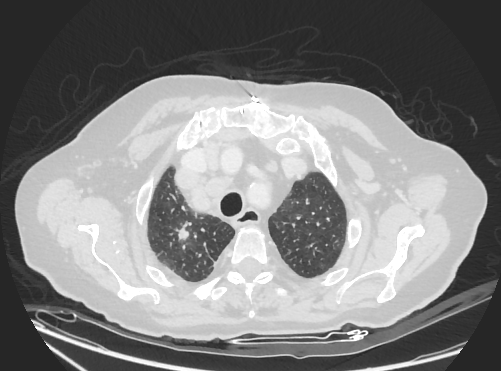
CT of the chest, series of four axial images, cranial to caudal, lung window settings.
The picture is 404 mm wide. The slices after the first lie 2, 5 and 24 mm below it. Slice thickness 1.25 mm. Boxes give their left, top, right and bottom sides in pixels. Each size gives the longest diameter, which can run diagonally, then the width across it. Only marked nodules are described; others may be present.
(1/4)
There is a solid nodule in the right upper lobe, measuring about 16 by 9 mm. It is larger on the slices above. Position: left=178, top=222, right=188, bottom=240.
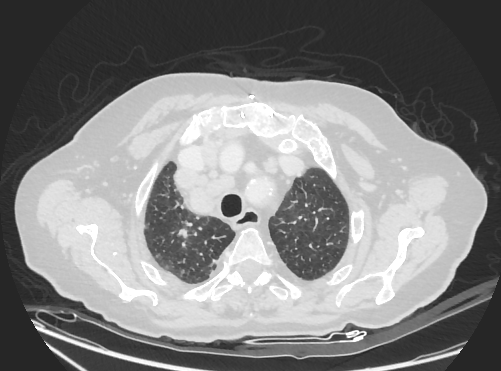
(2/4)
About 8 mm here. It is larger on the slices above. Its bounding box is left=178, top=229, right=188, bottom=237.
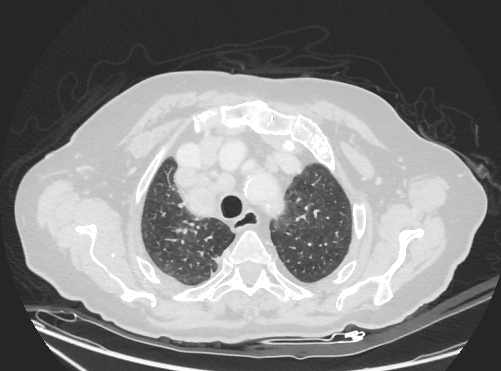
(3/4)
The nodule measures about 10 by 6 mm here. This slice passes near its lower edge. Location on the image: left=176, top=228, right=188, bottom=234.
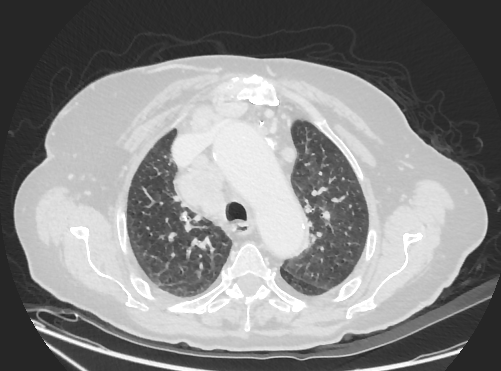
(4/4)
No nodule is recorded at this level.
Summary: Nodule in the right upper lobe, up to 16 mm on these images.